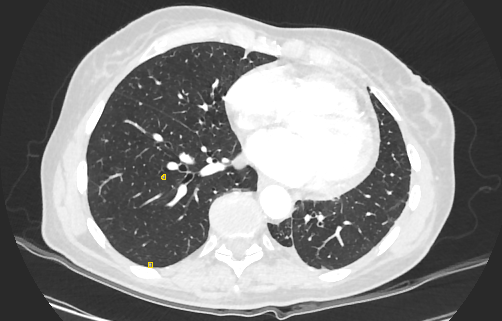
Thoracic CT with intravenous contrast, transverse slice, lung window (level -550, width 1400 HU).
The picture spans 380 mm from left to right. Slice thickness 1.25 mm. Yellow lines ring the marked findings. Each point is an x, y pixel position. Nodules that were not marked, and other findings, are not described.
Two nodules are seen on this slice. (1) 0.3 x 0.3 cm nodule in the lower zone of the right lung, posterior, abutting the pleura, at (150, 264). (2) 0.3 x 0.2 cm nodule in the lower zone of the right lung, at (163, 177).